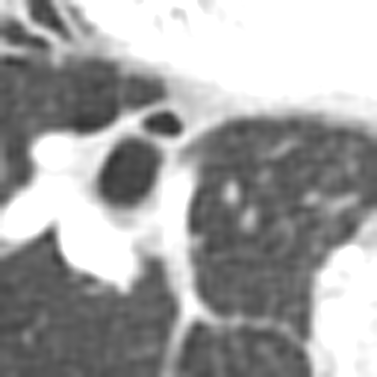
CT of the lungs, targeted transverse slice, lung window (level -600, width 1600 HU).
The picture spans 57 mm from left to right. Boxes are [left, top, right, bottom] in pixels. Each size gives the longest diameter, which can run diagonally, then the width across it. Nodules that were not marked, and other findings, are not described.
Description: This slice shows a nodule of about 0.3 x 0.2 cm in the lung. This slice passes near its upper edge. It lies within [247, 212, 258, 234].